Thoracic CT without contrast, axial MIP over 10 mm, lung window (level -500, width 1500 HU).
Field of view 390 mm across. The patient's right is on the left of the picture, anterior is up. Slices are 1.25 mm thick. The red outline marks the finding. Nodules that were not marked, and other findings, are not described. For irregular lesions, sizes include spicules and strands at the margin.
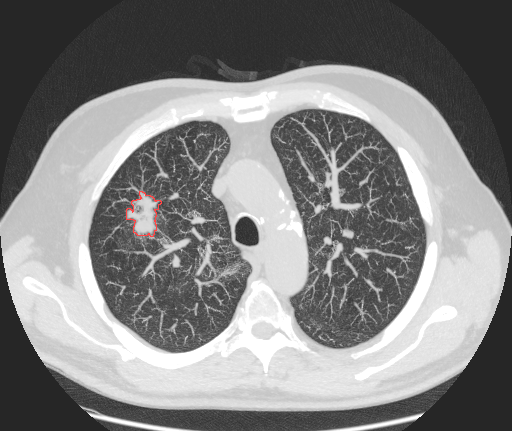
Findings: There is a solid pulmonary nodule in the right upper zone, measuring about 3.4 x 2.8 cm.
Conclusion: 3.4 cm solid pulmonary nodule in the right upper zone.